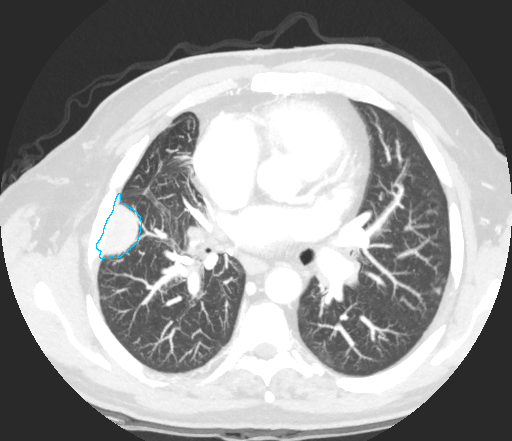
CT of the chest, contrast-enhanced, 9 mm axial MIP, lung window settings.
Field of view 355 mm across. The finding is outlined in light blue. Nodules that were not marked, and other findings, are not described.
On this image: Solid mass in the mid zone of the right lung, about 46 x 26 mm.
IMPRESSION: Solid mass in the mid zone of the right lung, 46 mm.